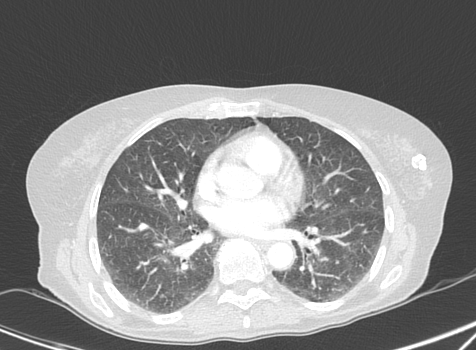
CT of the chest with intravenous contrast, axial slice, lung window.
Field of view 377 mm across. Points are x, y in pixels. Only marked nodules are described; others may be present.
{"findings": "There are two pulmonary nodules on this slice. (1) Lung nodule, 0.4 x 0.3 cm, in the right lung, posteriorly, subpleural, at (162, 296). (2) Lung nodule, 0.4 x 0.3 cm, in the left lung, posterior, away from the chest wall, at (338, 262).", "impression": "Multiple pulmonary nodules in both lungs, up to 0.4 cm here."}